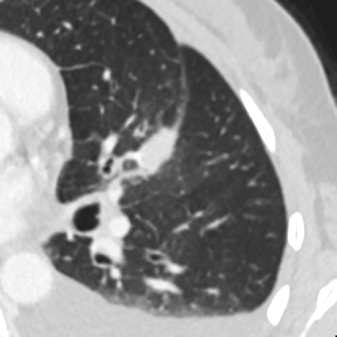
CT of the lungs, targeted axial slice, lung window (level -450, width 1500 HU).
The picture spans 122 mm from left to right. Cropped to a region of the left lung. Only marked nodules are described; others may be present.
- Findings: This slice shows a solid mass of about 25 x 13 mm in the left lung. It is larger on the slices below.